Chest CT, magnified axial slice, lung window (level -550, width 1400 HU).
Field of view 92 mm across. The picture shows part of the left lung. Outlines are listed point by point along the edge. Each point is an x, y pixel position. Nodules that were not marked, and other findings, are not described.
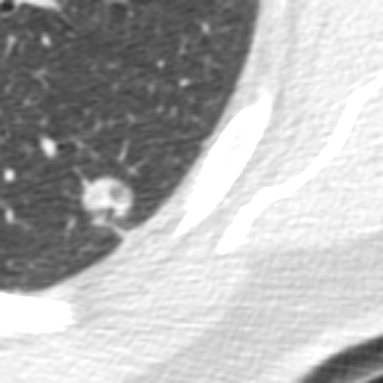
Solid pulmonary nodule in the left lung, about 1.3 x 1.2 cm. Outline: 95,180 86,195 83,211 107,214 113,220 126,219 134,208 134,192 113,180.